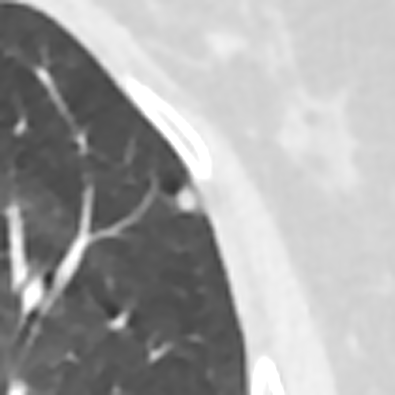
CT of the lungs, transverse slice, magnified, lung window.
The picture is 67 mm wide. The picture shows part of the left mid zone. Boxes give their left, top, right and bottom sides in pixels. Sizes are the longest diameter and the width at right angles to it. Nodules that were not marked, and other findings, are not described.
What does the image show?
There is a pulmonary nodule in the mid zone of the left lung, against the costal pleura, measuring about 5 mm.
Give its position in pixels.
It lies within left=177, top=192, right=201, bottom=217.